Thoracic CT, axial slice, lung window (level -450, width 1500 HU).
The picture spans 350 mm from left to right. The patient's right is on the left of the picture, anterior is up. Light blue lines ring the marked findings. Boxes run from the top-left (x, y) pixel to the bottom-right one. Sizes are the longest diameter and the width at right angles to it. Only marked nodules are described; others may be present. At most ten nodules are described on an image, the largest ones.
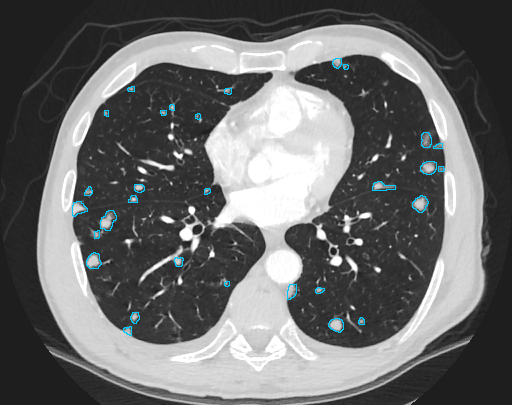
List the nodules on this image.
Numerous pulmonary nodules are seen on this slice. (1) 1.0 x 1.0 cm nodule in the right lung, abutting the pleura, within (73, 202) to (86, 215). (2) Nodule, 1.0 x 0.9 cm, in the right lower lung, within (87, 253) to (100, 267). (3) Nodule, 1.4 x 0.9 cm, in the lower zone of the right lung, within (101, 211) to (115, 229). (4) 0.7 x 0.5 cm nodule in the right lower lung, posterior, subpleural, within (131, 313) to (138, 322). (5) 1.0 x 0.6 cm nodule in the left lower zone, posterior, within (288, 285) to (295, 298). (6) 1.0 x 0.8 cm nodule in the left lower lung, posteriorly, peripheral, within (329, 319) to (342, 331). (7) 1.5 x 0.6 cm cluster of touching nodules or irregular nodule in the lower zone of the left lung, within (373, 182) to (394, 189). (8) 1.1 x 1.0 cm nodule in the left lower lung, within (413, 196) to (427, 211). (9) Nodule, 1.0 x 0.7 cm, in the left lower zone, anterior, within (422, 133) to (430, 146). (10) 1.1 x 0.8 cm nodule in the left lower zone, peripheral, within (421, 162) to (435, 173).